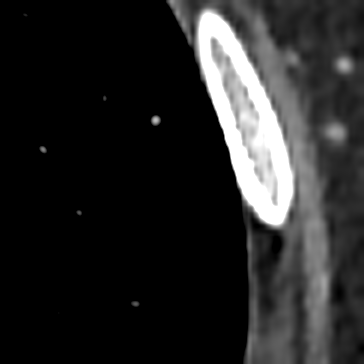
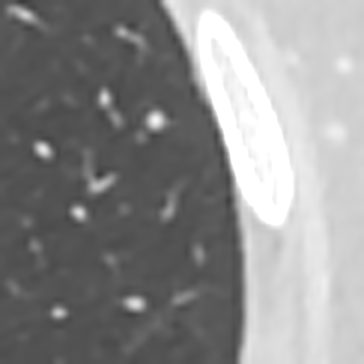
Chest CT, several views of one nodule.
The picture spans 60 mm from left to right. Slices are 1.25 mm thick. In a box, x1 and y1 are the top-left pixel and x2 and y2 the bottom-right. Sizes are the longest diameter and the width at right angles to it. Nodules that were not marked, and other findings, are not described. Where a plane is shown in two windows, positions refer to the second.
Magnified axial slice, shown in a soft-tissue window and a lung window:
A nodule is seen in the lung, subpleural; it measures about 4 mm on this slice. Distance to the pleura is about 6 mm. Its bounding box is x1=145 y1=113 x2=166 y2=130.
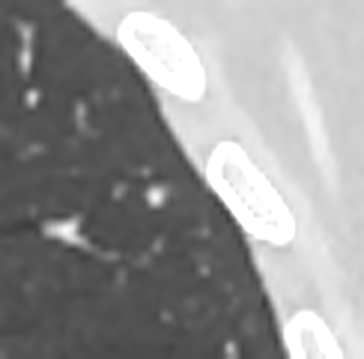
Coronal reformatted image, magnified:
There is a nodule in the lung, measuring about 3 mm. Its bounding box is x1=148 y1=191 x2=165 y2=205.
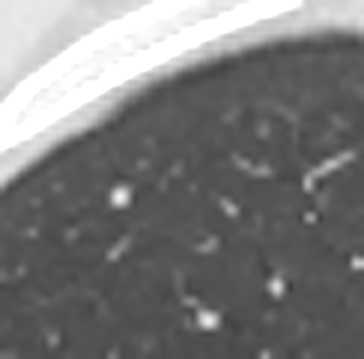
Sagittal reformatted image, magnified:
There is a nodule in the lung, measuring about 3 mm. Location on the image: x1=115 y1=191 x2=129 y2=205.
IMPRESSION: Nodule in the lung. It is 4 mm at its widest and spans 2 mm craniocaudally.